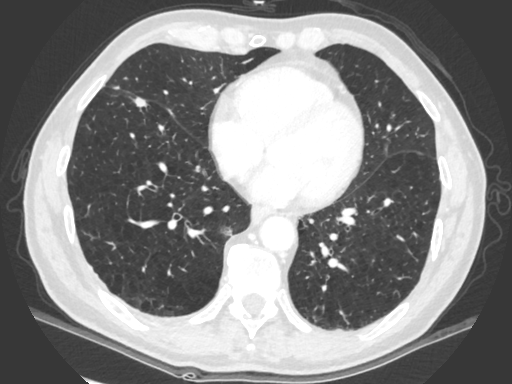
CT of the lungs with intravenous contrast, transverse slice, lung window settings.
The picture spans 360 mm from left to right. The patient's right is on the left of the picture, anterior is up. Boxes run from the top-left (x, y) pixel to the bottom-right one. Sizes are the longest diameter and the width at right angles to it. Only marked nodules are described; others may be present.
Description: A nodule is seen in the right lower zone, anteriorly, away from the chest wall; it measures about 9 by 7 mm on this slice. It lies within (136, 99) to (147, 107).
IMPRESSION: Right lower lung: nodule, 9 mm.